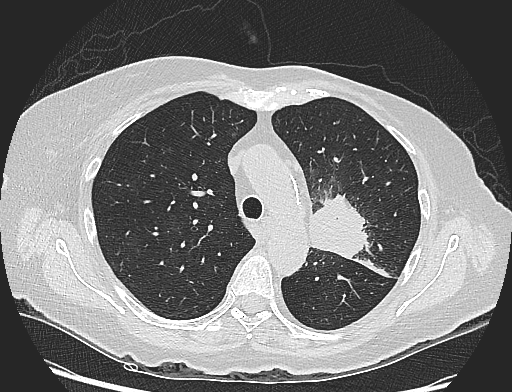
Thoracic CT, axial image at the level of the upper lung zones, lung window settings.
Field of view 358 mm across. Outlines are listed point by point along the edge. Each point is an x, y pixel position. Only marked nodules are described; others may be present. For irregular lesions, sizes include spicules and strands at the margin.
- Findings: An irregularly shaped solid mass is seen in the left upper lobe; it measures about 78 x 43 mm on this slice.
- Appearance: It is dense throughout, with no ground-glass part.
- Position: Its edge follows (310, 201) (310, 246) (391, 277) (368, 259) (351, 258) (363, 243) (367, 251) (366, 233) (360, 231) (366, 226) (364, 219) (344, 206) (344, 194) (326, 198) (325, 206) (313, 215).